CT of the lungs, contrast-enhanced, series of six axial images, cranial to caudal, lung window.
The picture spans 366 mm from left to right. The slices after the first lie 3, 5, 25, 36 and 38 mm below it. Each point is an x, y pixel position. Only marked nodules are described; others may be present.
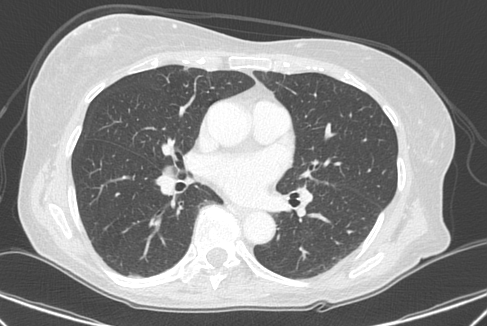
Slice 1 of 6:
Nodule in the mid zone of the right lung, anterior, about 4 x 2 mm. It lies at (185, 69).
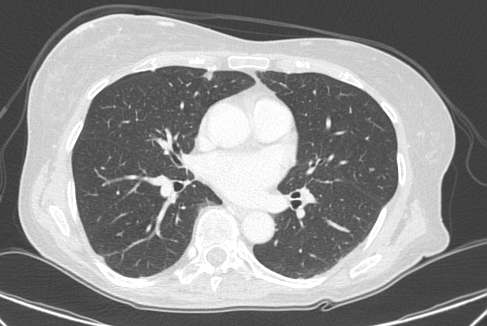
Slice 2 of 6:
This slice shows a nodule of about 7 mm in the right mid lung, anteriorly. Position: (209, 75).
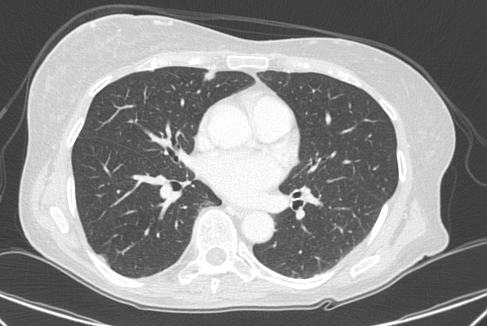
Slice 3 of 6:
Nodule in the right mid lung, anteriorly, about 12 x 7 mm. Location on the image: (208, 77).
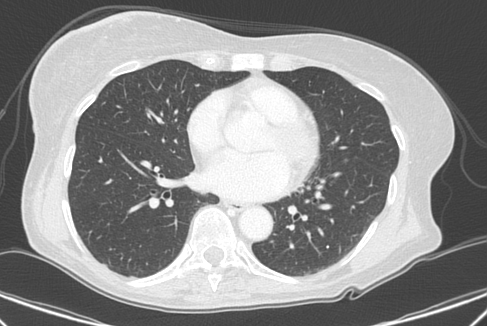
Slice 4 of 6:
This slice shows a nodule of about 3 mm in the lower zone of the left lung, posterior. Position: (327, 247).
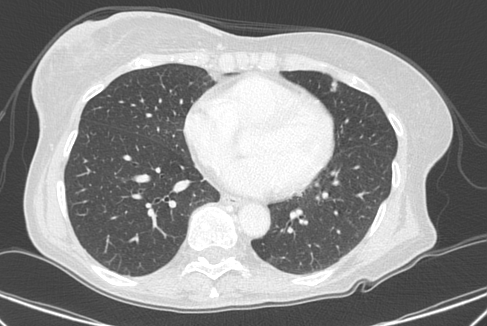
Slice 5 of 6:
There are two pulmonary nodules on this slice. (1) Solid nodule, 10 x 7 mm, in the right lung, anteriorly, at (214, 76). (2) 9 x 5 mm nodule in the left lower lung, anteriorly, in contact with the chest wall pleura, at (334, 86).
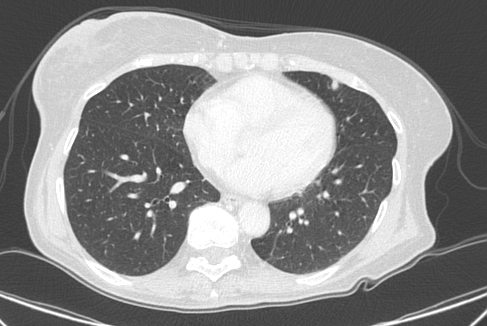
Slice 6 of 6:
There is a nodule in the lower zone of the left lung, anterior, in contact with the chest wall pleura, measuring about 9 x 7 mm. Position: (335, 85).
IMPRESSION: These slices show multiple nodules in both lungs.